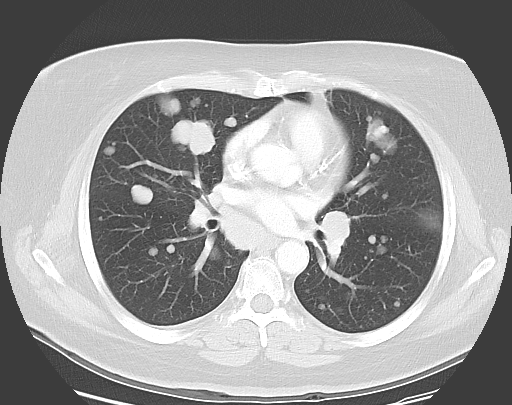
Chest CT, an overview slice, then enlarged views.
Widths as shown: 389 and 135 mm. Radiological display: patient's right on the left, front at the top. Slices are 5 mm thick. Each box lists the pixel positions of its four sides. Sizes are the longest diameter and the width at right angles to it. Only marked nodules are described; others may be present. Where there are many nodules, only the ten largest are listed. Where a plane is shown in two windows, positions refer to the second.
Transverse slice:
This slice shows many lesions. (1) Nodule, 13 x 8 mm, in the right mid lung, anterior, subpleural, within left=104, top=142, right=116, bottom=156. (2) 19 x 15 mm nodule in the right mid lung, away from the chest wall, within left=131, top=183, right=152, bottom=203. (3) 9 x 7 mm nodule in the right mid lung, surrounded by aerated lung, within left=148, top=247, right=159, bottom=256. (4) Solid nodule, 18 x 15 mm, in the right mid lung, anteriorly, close to the pleura, within left=158, top=98, right=179, bottom=116. (5) 38 x 29 mm solid lung mass in the mid zone of the right lung, anterior, close to the pleura, within left=169, top=119, right=216, bottom=153. (6) 10 x 8 mm nodule in the mid zone of the right lung, anterior, within left=224, top=118, right=236, bottom=127. (7) 25 x 24 mm nodule in the left mid lung, within left=320, top=211, right=350, bottom=241. (8) Nodule, 10 x 8 mm, in the left mid zone, anteriorly, away from the chest wall, within left=369, top=153, right=380, bottom=164. (9) Lung mass, 35 x 24 mm, in the mid zone of the left lung, anteriorly, peripheral, within left=366, top=111, right=397, bottom=156. (10) 8 mm nodule in the left mid zone, surrounded by aerated lung, within left=376, top=246, right=386, bottom=254.
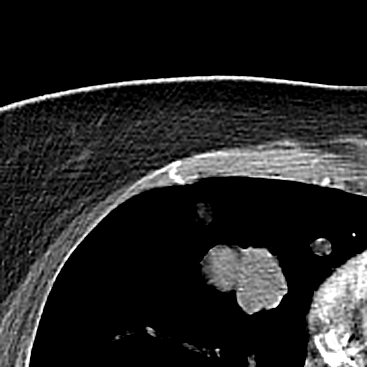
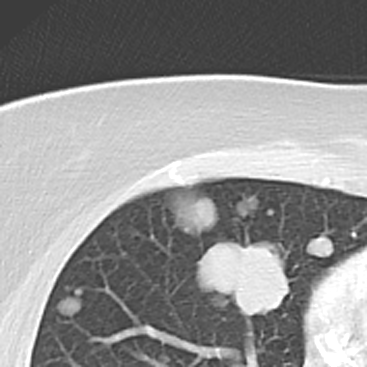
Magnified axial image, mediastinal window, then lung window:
This slice shows six pulmonary lesions. (1) Nodule, 13 x 8 mm, in the right lung, peripheral, within left=58, top=288, right=84, bottom=318. (2) Solid nodule, 18 x 15 mm, in the right mid zone, peripheral, within left=170, top=197, right=215, bottom=235. (3) 38 x 29 mm solid lung mass in the right mid lung, subpleural, within left=193, top=241, right=291, bottom=312. (4) Nodule, 9 x 7 mm, in the right lung, within left=238, top=197, right=258, bottom=218. (5) Nodule, 3 mm, in the right lung, within left=266, top=209, right=273, bottom=217. (6) 10 x 8 mm nodule in the right lung, within left=307, top=238, right=333, bottom=258.
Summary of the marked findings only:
These slices show multiple lesions in both lungs.